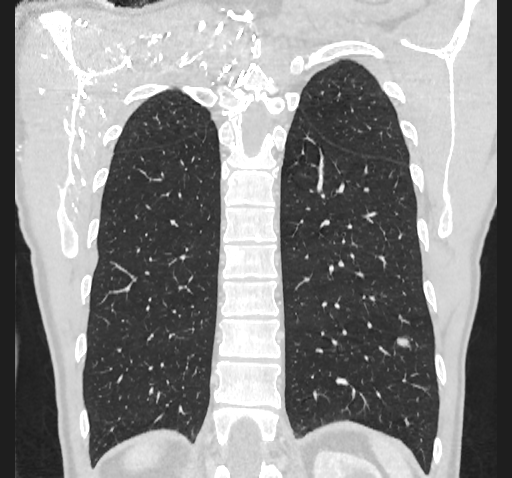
CT of the chest with intravenous contrast, coronal reformatted image, lung window (level -450, width 1500 HU).
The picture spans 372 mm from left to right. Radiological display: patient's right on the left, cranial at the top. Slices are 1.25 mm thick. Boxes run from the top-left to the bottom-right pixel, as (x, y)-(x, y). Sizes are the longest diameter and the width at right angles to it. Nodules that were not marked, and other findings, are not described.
FINDINGS: Lung nodule in the left lower lobe, about 1.2 x 0.9 cm. It lies within (397, 337)-(411, 346).
Summary: Left lower lobe: lung nodule, 1.2 cm.